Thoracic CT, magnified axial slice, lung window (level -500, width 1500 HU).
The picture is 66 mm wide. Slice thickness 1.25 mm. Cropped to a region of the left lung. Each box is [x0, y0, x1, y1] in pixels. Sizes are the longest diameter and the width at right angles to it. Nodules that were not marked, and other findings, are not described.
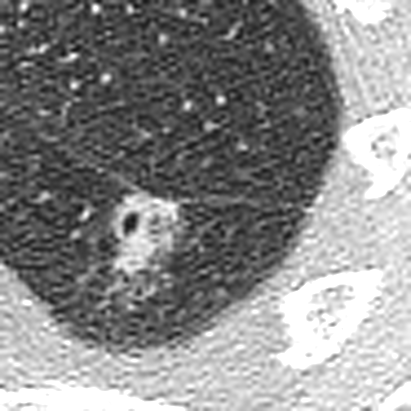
Solid lung nodule in the left lung, about 12 by 9 mm. Position: [119, 194, 173, 269].